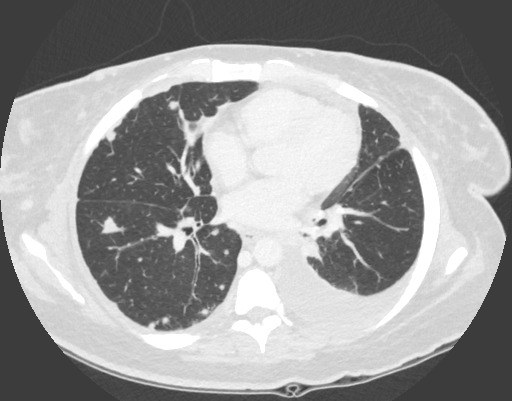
CT of the lungs with intravenous contrast, axial slice, lung window.
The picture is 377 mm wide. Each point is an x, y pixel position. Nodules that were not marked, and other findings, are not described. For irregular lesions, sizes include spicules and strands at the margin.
At least nine nodules are seen on this slice. (1) Nodule, 1.3 x 0.8 cm, in the right lung, anterior, at (111, 138). (2) Nodule, 1.7 x 1.4 cm, in the right lung, surrounded by aerated lung, at (111, 226). (3) 0.5 x 0.3 cm nodule in the right lung, away from the chest wall, at (140, 259). (4) 1.6 x 0.7 cm cluster of touching nodules or irregular nodule in the right lung, posterior, in contact with the chest wall pleura, at (153, 325). (5) Nodule, 0.9 x 0.7 cm, in the right lung, anteriorly, subpleural, at (174, 106). (6) 0.6 x 0.5 cm nodule in the right lower zone, posteriorly, at (206, 311). (7) 0.5 x 0.4 cm nodule in the right lung, at (215, 231). (8) 0.6 x 0.4 cm nodule in the right lung, posteriorly, at (221, 286). (9) Nodule, 0.4 x 0.3 cm, in the right lung, at (226, 252).